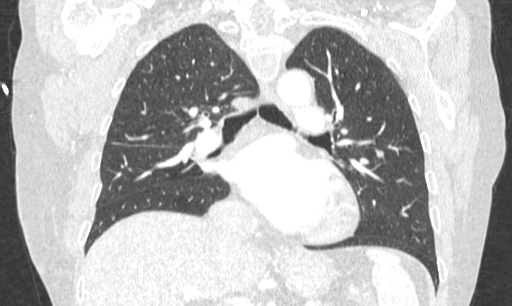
Thoracic CT, coronal reformatted image, lung window settings.
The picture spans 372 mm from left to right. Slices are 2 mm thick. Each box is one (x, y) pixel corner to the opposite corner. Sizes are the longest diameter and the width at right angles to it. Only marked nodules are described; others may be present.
On this image: This plane shows a nodule of about 0.6 x 0.6 cm in the mid zone of the left lung. Position: (377, 150) to (384, 156).
Conclusion: Nodule in the left mid zone, 0.6 cm in average diameter.